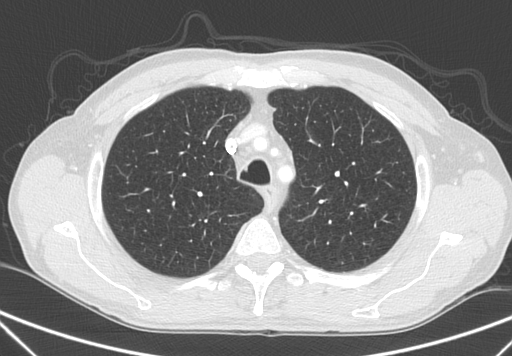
Chest CT, contrast-enhanced, three axial slices from top to bottom, lung window (level -600, width 1600 HU).
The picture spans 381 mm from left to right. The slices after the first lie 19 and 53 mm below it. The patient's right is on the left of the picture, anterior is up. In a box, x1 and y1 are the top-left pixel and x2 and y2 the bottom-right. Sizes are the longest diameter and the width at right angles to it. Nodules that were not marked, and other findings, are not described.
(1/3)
No marked nodule on this slice.
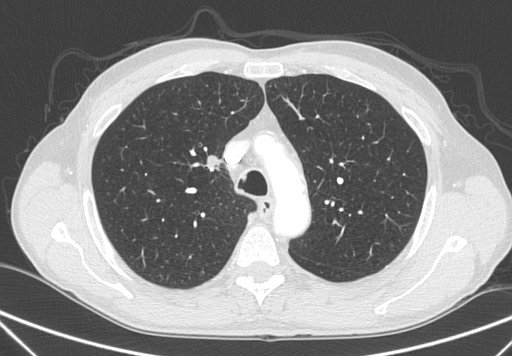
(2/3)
A solid nodule is seen in the right upper lobe, against the mediastinum or hilum; it measures about 1.1 x 0.9 cm on this slice. Position: x1=207 y1=155 x2=220 y2=167.
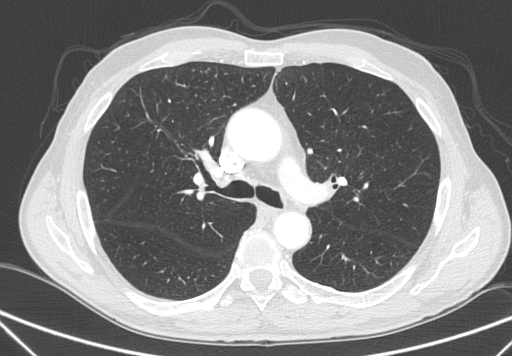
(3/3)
No marked nodule on this slice.
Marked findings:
Solid nodule in the right upper lobe, up to 1.1 cm on these images.